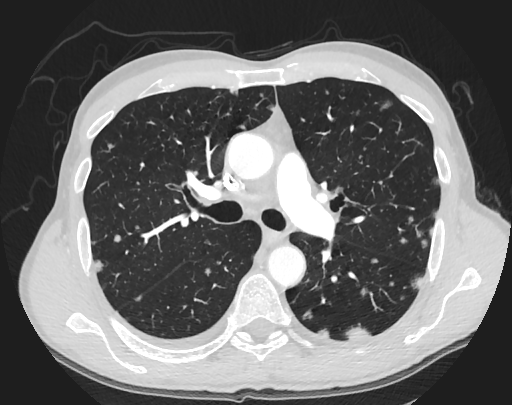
Thoracic CT with intravenous contrast, transverse slice, lung window settings.
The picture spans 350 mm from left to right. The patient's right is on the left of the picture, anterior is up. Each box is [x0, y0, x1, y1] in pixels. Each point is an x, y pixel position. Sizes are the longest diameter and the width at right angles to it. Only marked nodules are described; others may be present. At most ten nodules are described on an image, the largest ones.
Description: This slice shows many nodules. (1) 0.9 x 0.7 cm nodule in the right mid zone, posteriorly, within [94, 262, 103, 272]. (2) 0.5 x 0.4 cm nodule in the right mid zone, surrounded by aerated lung, within [114, 235, 120, 241]. (3) Nodule, 1.0 x 0.7 cm, in the left mid lung, posteriorly, within [316, 329, 330, 338]. (4) Nodule, 1.8 x 1.0 cm, in the mid zone of the left lung, posteriorly, abutting the pleura, within [345, 327, 370, 340]. (5) Nodule, 0.6 x 0.5 cm, in the mid zone of the left lung, posterior, within [362, 286, 368, 295]. (6) Cluster of touching nodules or irregular nodule, 1.0 x 0.6 cm, in the mid zone of the left lung, anterior, within [380, 100, 392, 110]. (7) Nodule, 0.6 x 0.5 cm, in the left mid lung, surrounded by aerated lung, within [400, 237, 408, 244]. (8) 1.0 x 0.8 cm nodule in the mid zone of the left lung, posteriorly, in contact with the chest wall pleura, within [411, 276, 423, 288]. (9) Nodule, 0.8 x 0.6 cm, in the left mid zone, abutting the pleura, within [420, 237, 428, 248]. (10) Nodule, 0.7 x 0.3 cm, in the mid zone of the left lung, abutting the pleura, at (431, 230).
Impression: Multiple pulmonary nodules in both lungs, up to 1.8 cm here.